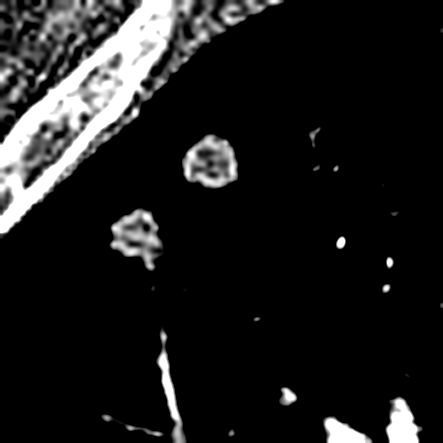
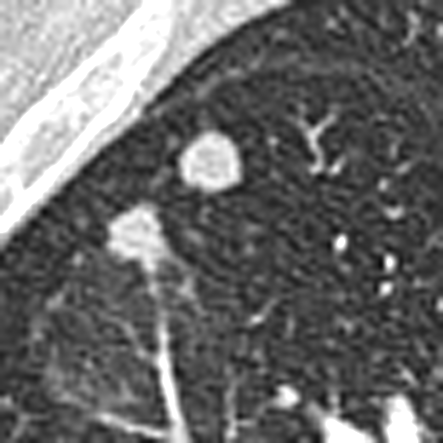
Thoracic CT, enlarged transverse slice, mediastinal window, then lung window.
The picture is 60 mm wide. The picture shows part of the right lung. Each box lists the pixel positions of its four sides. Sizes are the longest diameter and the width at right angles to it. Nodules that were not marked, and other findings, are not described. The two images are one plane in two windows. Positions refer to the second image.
Findings: A rounded solid pulmonary nodule is seen in the right lung, subpleural; it measures about 0.7 x 0.7 cm on this slice. It is dense throughout, with no ground-glass part. It lies within left=184, top=138, right=235, bottom=189.
Conclusion: Solid pulmonary nodule in the right lung, 0.7 cm in average diameter.